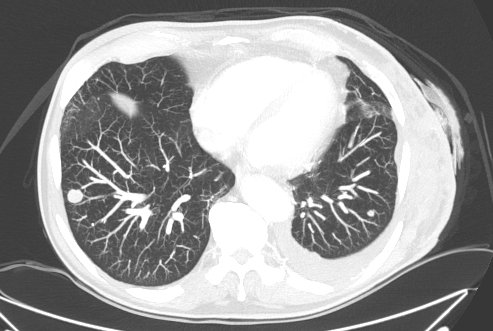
Thoracic CT with intravenous contrast, 11 mm axial MIP, lung window settings.
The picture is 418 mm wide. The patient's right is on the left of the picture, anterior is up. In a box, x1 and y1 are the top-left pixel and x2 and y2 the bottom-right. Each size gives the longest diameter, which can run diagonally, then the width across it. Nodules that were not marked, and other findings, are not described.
FINDINGS: This projection shows two pulmonary nodules. (1) 16 by 14 mm solid nodule in the right lung, within x1=67 y1=188 x2=84 y2=204. (2) 8 mm nodule in the left lower zone, posterior, within x1=367 y1=210 x2=375 y2=217.
IMPRESSION: Multiple pulmonary nodules in both lungs, up to 16 mm here.